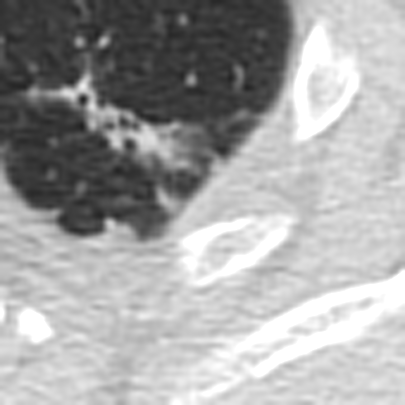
CT of the chest, five magnified axial slices from top to bottom, lung window (level -450, width 1500 HU).
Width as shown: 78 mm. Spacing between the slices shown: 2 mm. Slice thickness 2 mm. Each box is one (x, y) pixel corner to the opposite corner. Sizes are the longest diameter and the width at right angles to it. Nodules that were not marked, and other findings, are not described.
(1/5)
A nodule is seen in the lung; it measures about 12 by 9 mm on this slice. Its bounding box is (133, 124) to (185, 166).
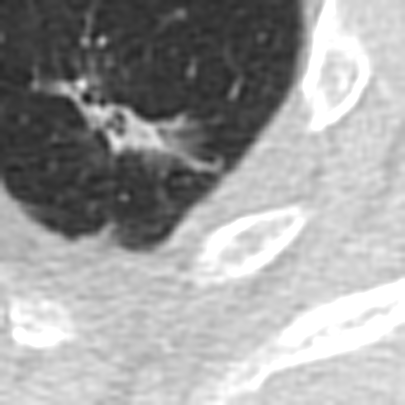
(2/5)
There is a nodule in the lung, measuring about 12 by 7 mm. Location on the image: (124, 111) to (175, 151).
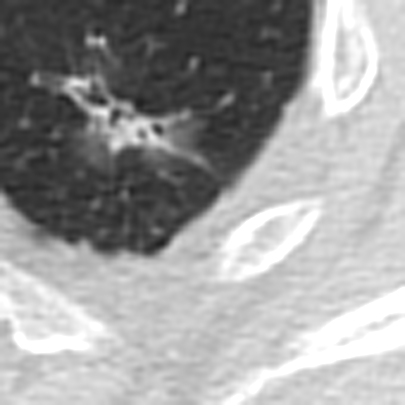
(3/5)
Nodule in the lung, about 8 by 6 mm. Its bounding box is (110, 115) to (151, 151).
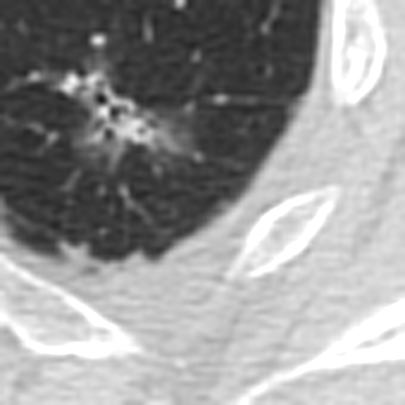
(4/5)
A nodule is seen in the lung; it measures about 8 by 6 mm on this slice. It lies within (114, 119) to (151, 146).
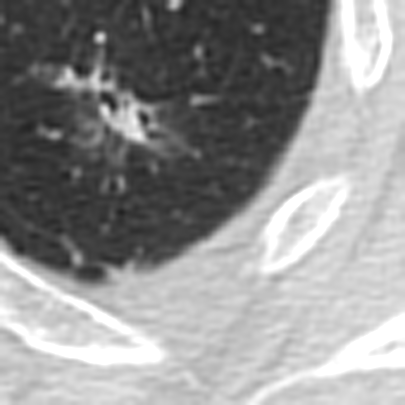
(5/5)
A nodule is seen in the lung; it measures about 10 by 8 mm on this slice. Its bounding box is (107, 102) to (151, 147).
IMPRESSION: Nodule in the lung, up to 12 mm on these images.